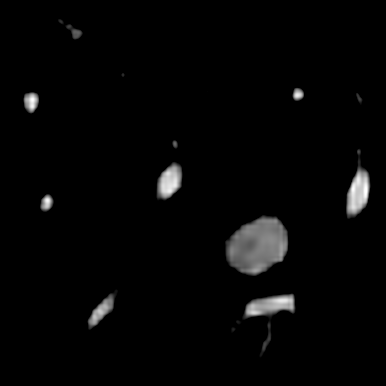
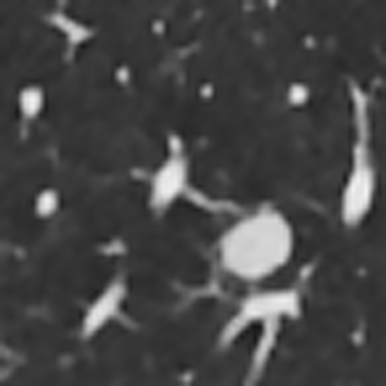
CT of the chest, targeted transverse slice, mediastinal window, then lung window.
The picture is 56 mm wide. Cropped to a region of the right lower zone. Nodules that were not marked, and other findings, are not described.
There is a solid nodule in the lower zone of the right lung, surrounded by aerated lung, measuring about 1.2 x 1.0 cm.